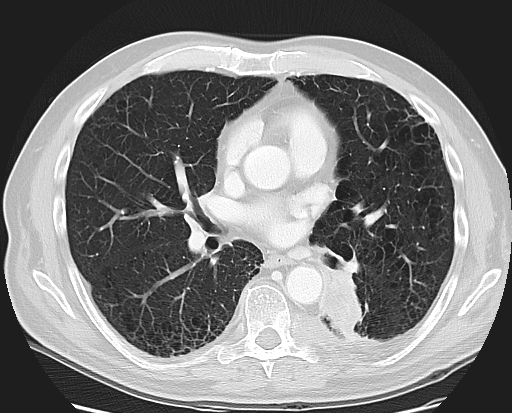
Chest CT, axial slice, lung window (level -450, width 1500 HU).
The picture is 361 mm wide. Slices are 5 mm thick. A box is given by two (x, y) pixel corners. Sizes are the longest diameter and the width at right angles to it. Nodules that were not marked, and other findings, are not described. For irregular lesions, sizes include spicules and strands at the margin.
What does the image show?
This slice shows a solid mass of about 67 x 33 mm in the left lung, posterior.
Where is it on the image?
Location on the image: (322, 267)-(379, 346).